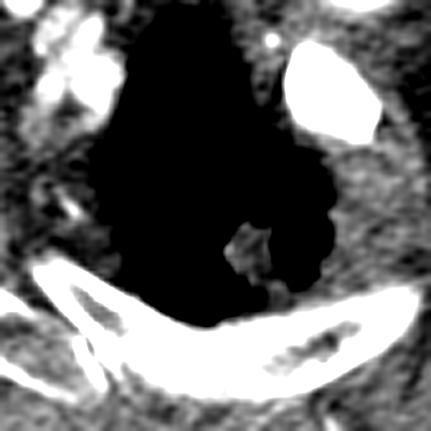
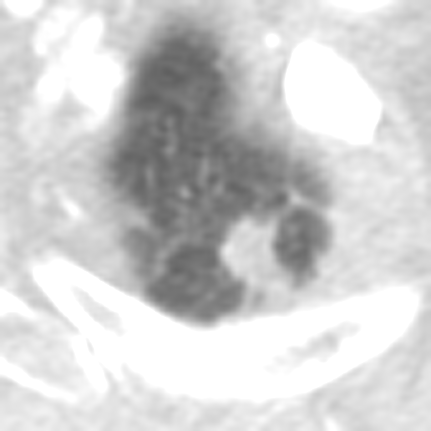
CT of the lungs, magnified axial slice, shown in a soft-tissue window and a lung window.
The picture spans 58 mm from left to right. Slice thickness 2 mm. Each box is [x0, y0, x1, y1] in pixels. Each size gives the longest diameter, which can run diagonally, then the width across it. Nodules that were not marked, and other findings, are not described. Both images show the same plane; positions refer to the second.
Description: This slice shows a nodule of about 1.3 x 1.0 cm in the lung, abutting the pleura. Position: [218, 213, 298, 298].
IMPRESSION: Nodule in the lung, 1.3 cm.